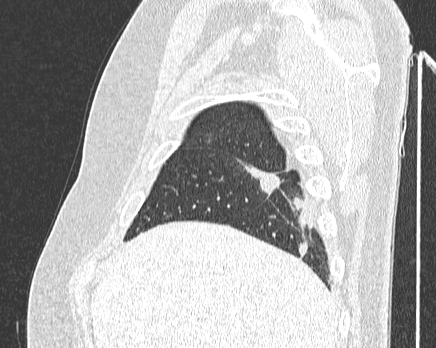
Chest CT, contrast-enhanced, sagittal reformatted image, lung window settings.
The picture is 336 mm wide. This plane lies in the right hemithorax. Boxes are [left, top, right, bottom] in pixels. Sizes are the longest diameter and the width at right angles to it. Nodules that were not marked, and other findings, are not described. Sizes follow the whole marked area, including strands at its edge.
FINDINGS: There are two pulmonary lesions on this plane. (1) Solid nodule, 32 x 18 mm, in the mid zone of the right lung, within [245, 165, 280, 195]. (2) 46 x 16 mm solid mass in the right lower zone, posteriorly, within [294, 197, 316, 256].
Summary: Two pulmonary lesions, the largest 46 mm on this plane.